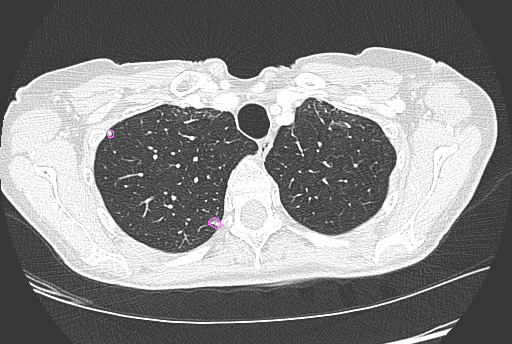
CT of the lungs, axial image through the upper lungs, lung window.
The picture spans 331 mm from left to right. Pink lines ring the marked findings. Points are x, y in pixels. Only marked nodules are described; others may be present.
{"findings": "There are two pulmonary nodules on this slice. (1) 4 mm nodule in the right upper zone, anterior, abutting the pleura, at (110, 133). (2) Solid nodule, 7 x 5 mm, in the upper zone of the right lung, posteriorly, at (214, 222).", "impression": "Multiple pulmonary nodules in the right lung, up to 7 mm here."}